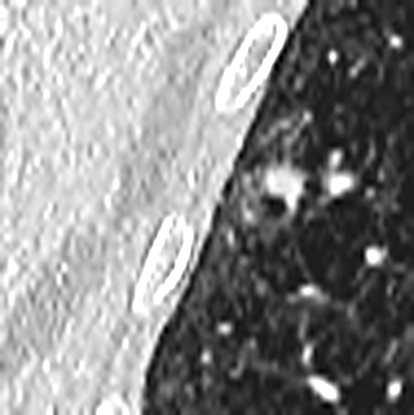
Chest CT, coronal reformatted image, magnified, lung window.
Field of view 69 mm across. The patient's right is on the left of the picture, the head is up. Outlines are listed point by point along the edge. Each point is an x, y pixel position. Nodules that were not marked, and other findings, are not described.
FINDINGS: This plane shows a solid nodule of about 0.7 x 0.6 cm in the lung. Outline: 268,171 268,195 304,193 306,177 292,167.